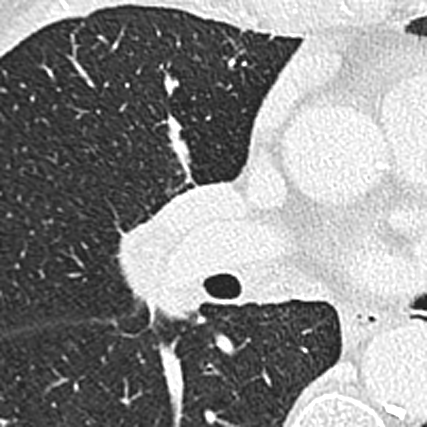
CT of the chest, series of seven magnified axial images, cranial to caudal, lung window settings.
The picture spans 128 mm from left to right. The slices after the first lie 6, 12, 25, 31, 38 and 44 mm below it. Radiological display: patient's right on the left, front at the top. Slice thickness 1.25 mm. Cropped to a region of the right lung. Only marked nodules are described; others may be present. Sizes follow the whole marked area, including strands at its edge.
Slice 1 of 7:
This slice shows an irregular mass or group of merging nodules of about 31 x 20 mm in the right lung. It is larger on the slices below.
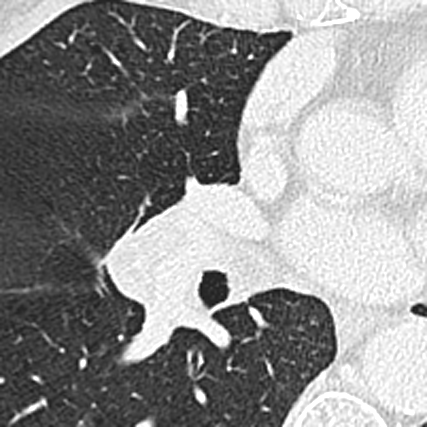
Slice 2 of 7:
A solid mass is seen in the right lung; it measures about 32 x 21 mm on this slice. It is larger on the slices below.
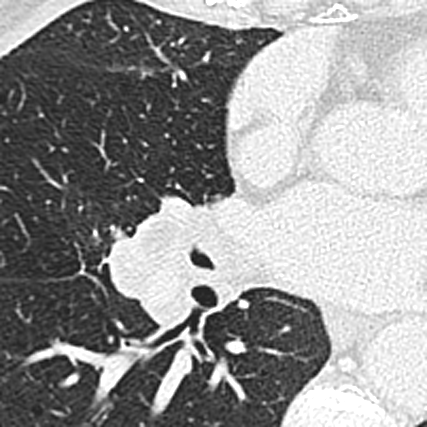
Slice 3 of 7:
A solid mass is seen in the right lung; it measures about 46 x 38 mm on this slice.
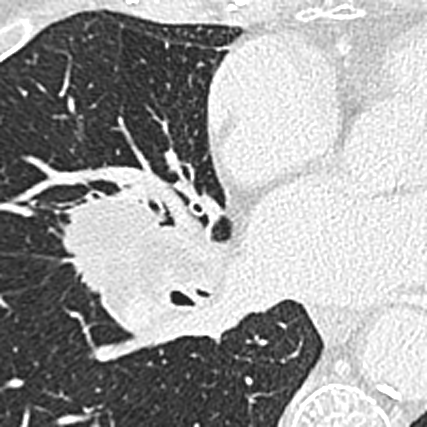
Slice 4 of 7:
There is a solid mass in the right lung, measuring about 49 x 40 mm.
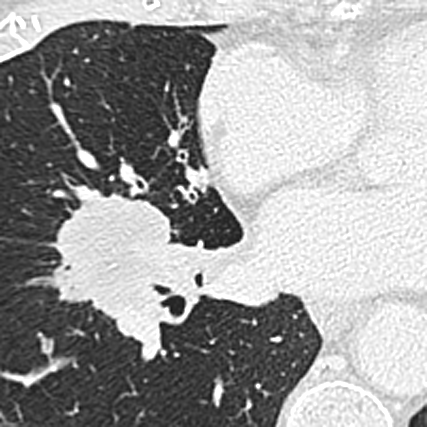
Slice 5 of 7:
Solid mass in the right lung, about 50 x 42 mm.
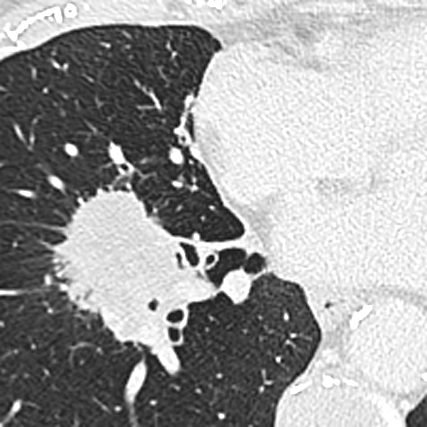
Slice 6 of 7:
This slice shows a solid mass of about 57 x 40 mm in the right lung.
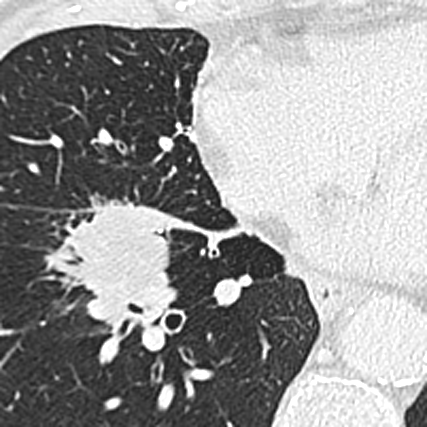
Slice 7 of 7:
There is a solid mass in the right lung, measuring about 38 x 36 mm.
Impression: Solid mass in the right lung, up to 57 mm on these images.